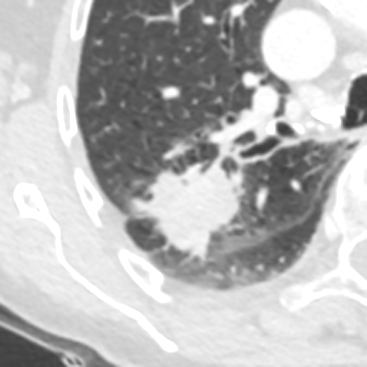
Thoracic CT, targeted axial image, lung window.
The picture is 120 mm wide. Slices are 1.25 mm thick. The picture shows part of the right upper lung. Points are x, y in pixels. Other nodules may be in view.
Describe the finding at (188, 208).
Solid mass in the upper zone of the right lung, about 34 x 32 mm. It is dense throughout, with no ground-glass part.